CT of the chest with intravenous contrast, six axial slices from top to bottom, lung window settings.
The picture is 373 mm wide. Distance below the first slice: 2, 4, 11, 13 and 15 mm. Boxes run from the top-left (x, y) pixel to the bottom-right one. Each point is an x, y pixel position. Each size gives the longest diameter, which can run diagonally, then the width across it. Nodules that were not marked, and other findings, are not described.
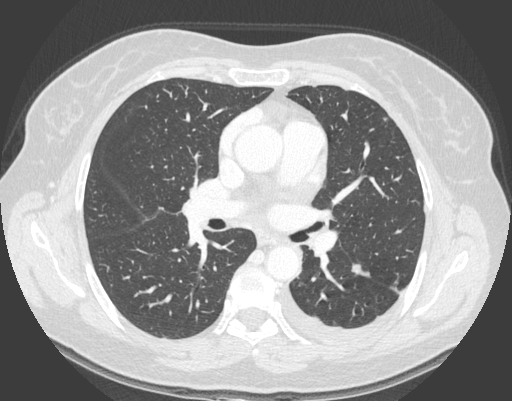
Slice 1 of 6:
There are two pulmonary nodules on this slice. (1) 0.8 x 0.8 cm solid pulmonary nodule in the mid zone of the left lung, posteriorly, away from the chest wall, within (352, 264) to (362, 274). (2) 0.4 x 0.3 cm solid pulmonary nodule in the left mid zone, anteriorly, at (385, 118).
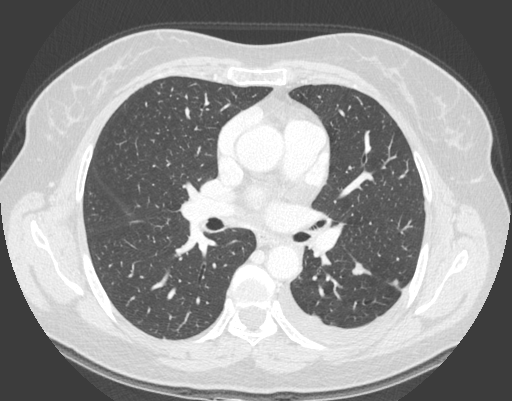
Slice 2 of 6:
Two nodules are seen on this slice. (1) 1.0 x 0.9 cm solid pulmonary nodule in the mid zone of the left lung, posteriorly, away from the chest wall, within (353, 263) to (366, 275). (2) 0.6 x 0.6 cm pulmonary nodule in the left mid lung, posterior, peripheral, within (392, 278) to (399, 286).
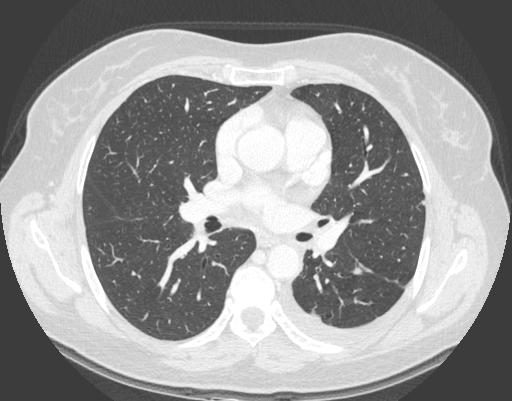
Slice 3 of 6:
This slice shows two pulmonary nodules. (1) Solid pulmonary nodule, 0.6 x 0.4 cm, in the left mid zone, posterior, within (354, 269) to (361, 274). (2) Pulmonary nodule, 0.3 x 0.3 cm, in the mid zone of the left lung, posteriorly, at (396, 281).
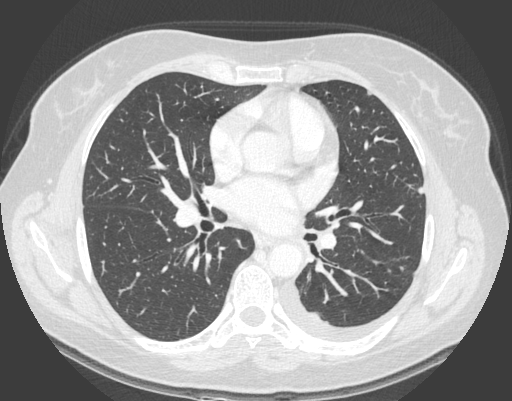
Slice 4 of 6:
A solid pulmonary nodule is seen in the left lung; it measures about 0.6 x 0.5 cm on this slice. Location on the image: (418, 187) to (424, 194).
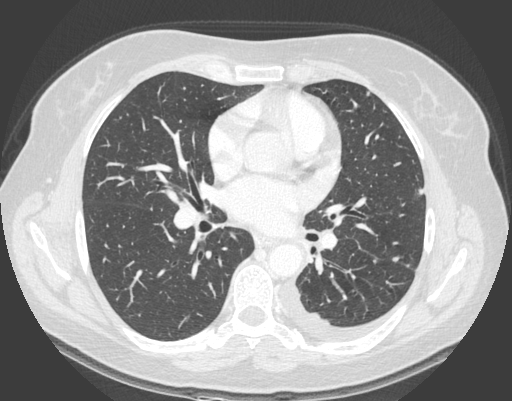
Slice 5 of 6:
This slice shows two pulmonary nodules. (1) Pulmonary nodule, 0.6 x 0.4 cm, in the left lung, posterior, close to the pleura, within (392, 257) to (400, 262). (2) Solid pulmonary nodule, 0.5 x 0.5 cm, in the left lung, at (421, 191).
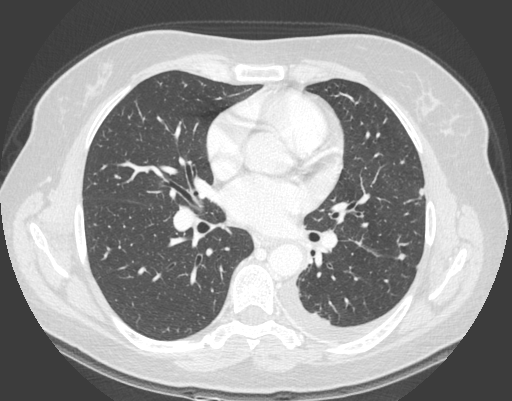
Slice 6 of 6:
Two nodules are seen on this slice. (1) Pulmonary nodule, 0.6 x 0.5 cm, in the left lung, posteriorly, peripheral, within (398, 254) to (406, 261). (2) 0.6 x 0.4 cm solid pulmonary nodule in the left lung, at (422, 190).
Impression: Multiple pulmonary nodules in the left lung.